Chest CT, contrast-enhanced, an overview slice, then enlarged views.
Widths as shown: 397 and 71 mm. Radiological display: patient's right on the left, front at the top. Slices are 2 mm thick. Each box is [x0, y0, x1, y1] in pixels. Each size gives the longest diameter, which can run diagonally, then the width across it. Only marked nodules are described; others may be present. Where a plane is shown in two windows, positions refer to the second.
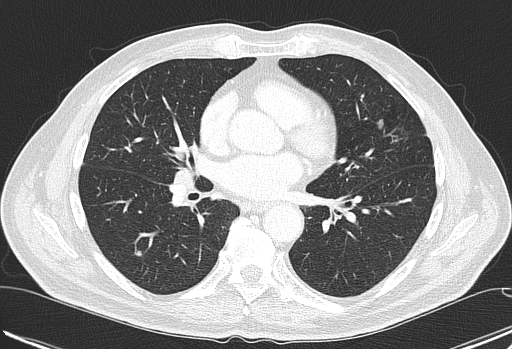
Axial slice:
A subsolid nodule is seen in the left lung, anterior, surrounded by aerated lung; it measures about 9 x 7 mm on this slice. Position: [376, 119, 384, 130].
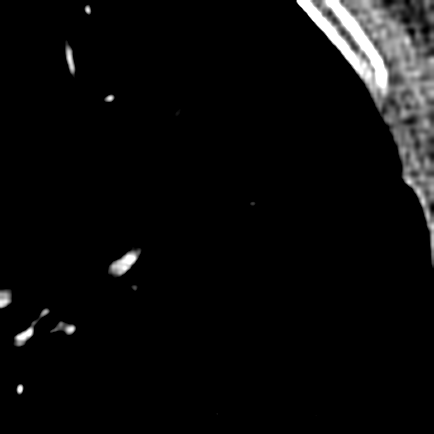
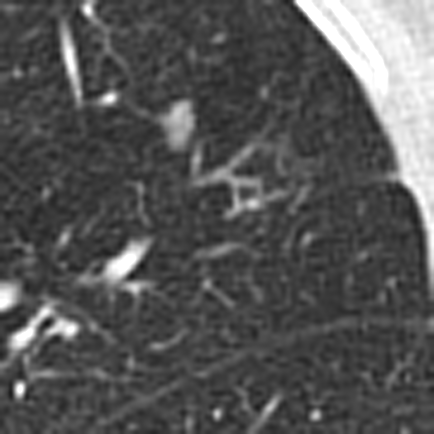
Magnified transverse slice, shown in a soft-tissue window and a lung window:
Subsolid nodule in the left lung, away from the chest wall, about 9 x 7 mm. It lies within [159, 100, 199, 156].
IMPRESSION: Subsolid nodule in the left lung, up to 9 mm on these images.